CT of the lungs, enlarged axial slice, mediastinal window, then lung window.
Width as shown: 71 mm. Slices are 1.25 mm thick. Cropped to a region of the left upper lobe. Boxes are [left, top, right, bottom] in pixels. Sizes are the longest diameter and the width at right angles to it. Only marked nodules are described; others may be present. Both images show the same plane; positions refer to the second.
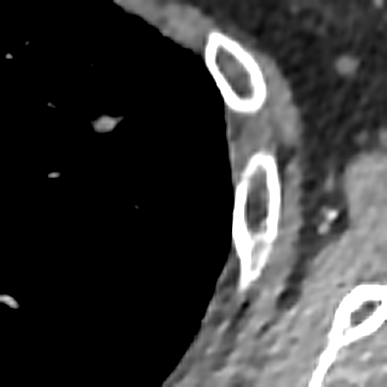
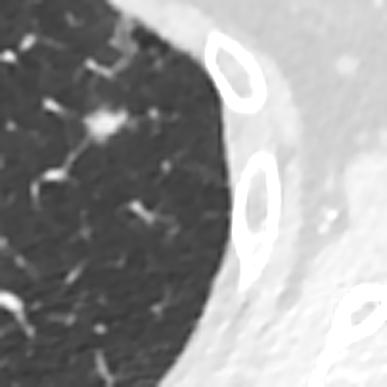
- Findings: There is a nodule in the left upper lobe, measuring about 9 by 7 mm.
- Position: [84, 107, 129, 147].
- Impression: 9 mm nodule in the left upper lobe.